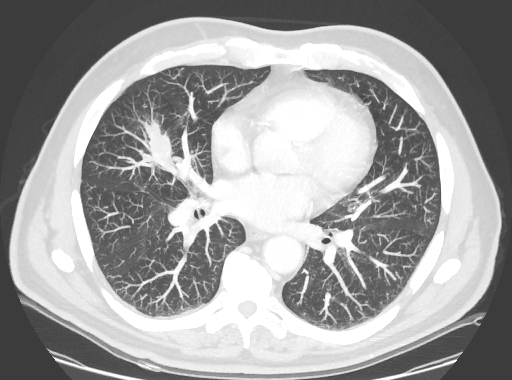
Chest CT, axial maximum intensity projection, 9 mm slab, lung window.
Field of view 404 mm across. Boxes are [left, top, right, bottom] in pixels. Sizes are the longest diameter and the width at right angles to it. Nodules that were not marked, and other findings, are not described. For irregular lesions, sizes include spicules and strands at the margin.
An irregular solid lung mass is seen in the right lung; it measures about 52 by 22 mm on this projection. Its bounding box is [141, 119, 179, 177].